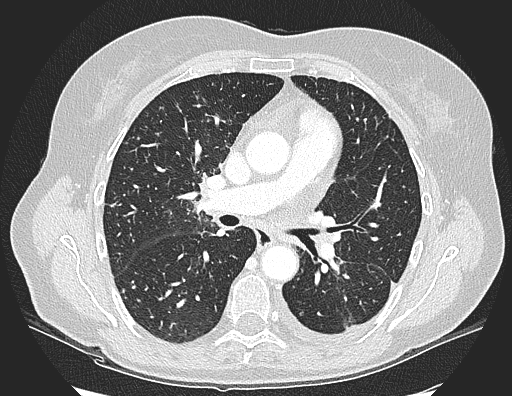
Thoracic CT, contrast-enhanced, axial slice through the mid lungs, lung window.
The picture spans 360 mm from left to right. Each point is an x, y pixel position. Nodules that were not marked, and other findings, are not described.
FINDINGS: This slice shows a nodule of about 0.3 x 0.2 cm in the mid zone of the right lung, anteriorly, subpleural. It lies at (139, 139).
Summary: Right mid lung: nodule, 0.3 cm.